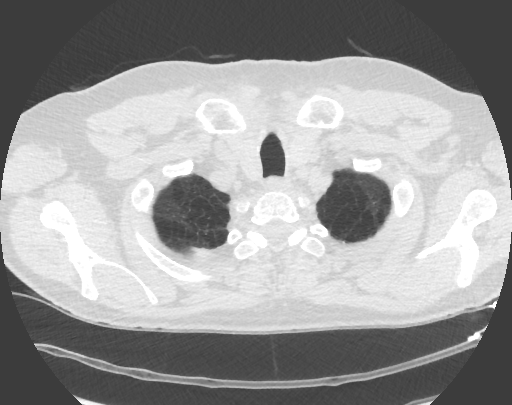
Chest CT, series of five axial images, cranial to caudal, lung window (level -600, width 1600 HU).
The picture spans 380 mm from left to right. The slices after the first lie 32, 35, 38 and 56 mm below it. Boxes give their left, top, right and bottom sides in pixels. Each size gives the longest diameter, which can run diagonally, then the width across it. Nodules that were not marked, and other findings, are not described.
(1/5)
No nodule is recorded at this level.
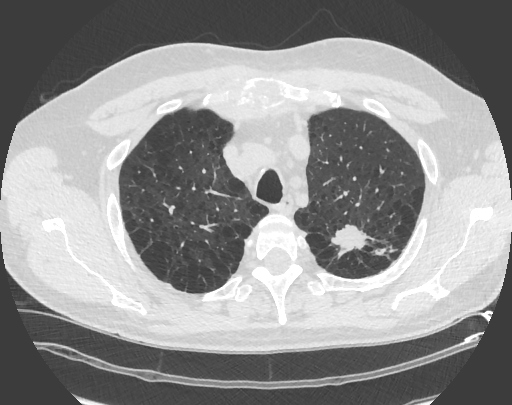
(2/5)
This slice shows a solid mass of about 2.9 x 2.0 cm in the left lung, posteriorly, peripheral. It is dense throughout, with no ground-glass part. Location on the image: left=332, top=225, right=370, bottom=251.
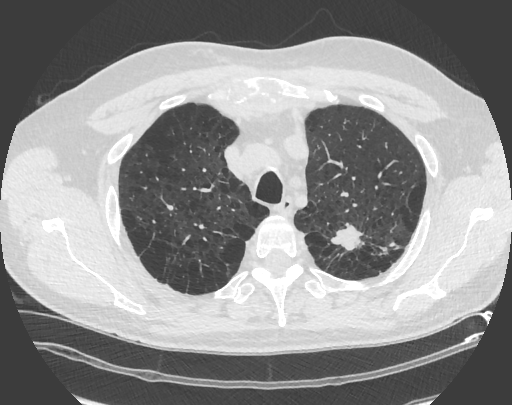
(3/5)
It measures about 2.6 x 1.8 cm on this slice. Its bounding box is left=330, top=225, right=363, bottom=249.
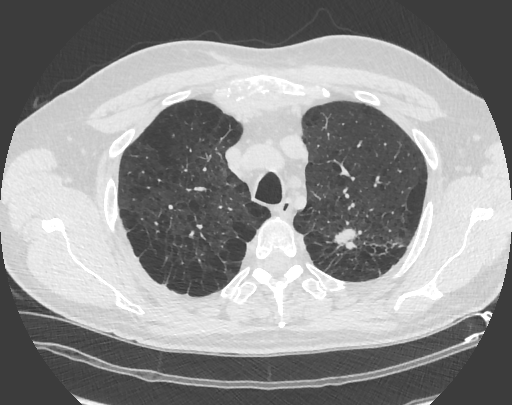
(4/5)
At this level it is about 1.8 x 1.6 cm. It is larger on the slices above. Its bounding box is left=335, top=228, right=357, bottom=250.
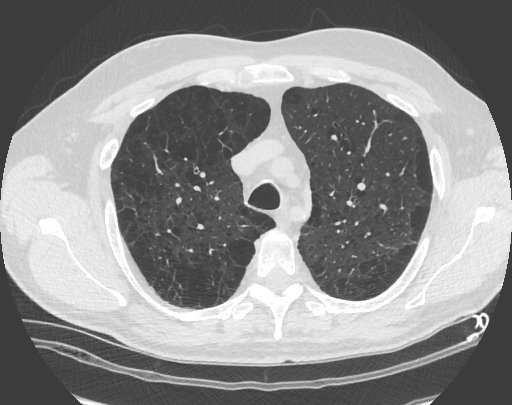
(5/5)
No nodule is marked on this slice.
IMPRESSION: Solid mass in the left lung. It is 2.9 x 2.0 cm at its widest and spans 20 mm craniocaudally.